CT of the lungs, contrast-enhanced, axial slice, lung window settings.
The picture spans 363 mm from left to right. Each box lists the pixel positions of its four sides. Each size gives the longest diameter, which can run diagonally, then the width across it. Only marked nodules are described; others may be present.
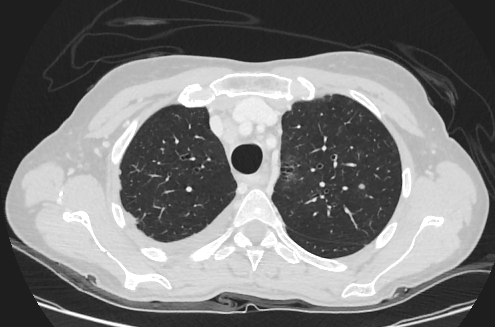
Findings: This slice shows a solid pulmonary nodule of about 6 by 4 mm in the left upper lung. It lies within left=358, top=184, right=365, bottom=189.